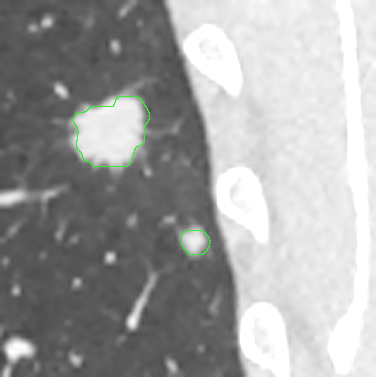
Chest CT, magnified coronal reformat, lung window.
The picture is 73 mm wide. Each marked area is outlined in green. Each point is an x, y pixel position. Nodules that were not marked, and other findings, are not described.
This plane shows two pulmonary nodules. (1) 1.6 x 1.4 cm solid nodule, at (107, 136). (2) Nodule, 0.5 x 0.5 cm, at (195, 242).